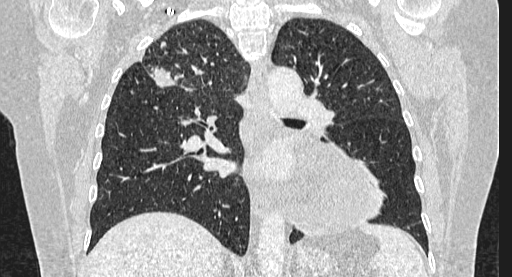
CT of the chest with intravenous contrast, coronal reformat, lung window (level -450, width 1500 HU).
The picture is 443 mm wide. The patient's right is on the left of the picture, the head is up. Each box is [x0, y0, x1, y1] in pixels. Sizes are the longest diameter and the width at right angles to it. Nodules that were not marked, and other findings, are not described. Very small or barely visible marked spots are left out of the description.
- Findings: There is a nodule in the right upper lobe, measuring about 6 mm.
- Position: [160, 40, 166, 45].